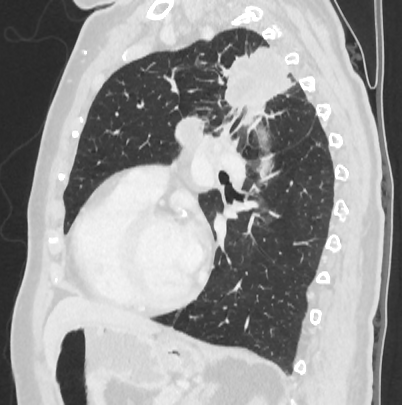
Thoracic CT with intravenous contrast, sagittal reformat, lung window (level -500, width 1500 HU).
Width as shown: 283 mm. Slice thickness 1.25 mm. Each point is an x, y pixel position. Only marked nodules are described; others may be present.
A solid mass is seen in the upper lung, posterior; it measures about 4.9 x 4.3 cm on this plane. It is dense throughout, with no ground-glass part. Position: (254, 80).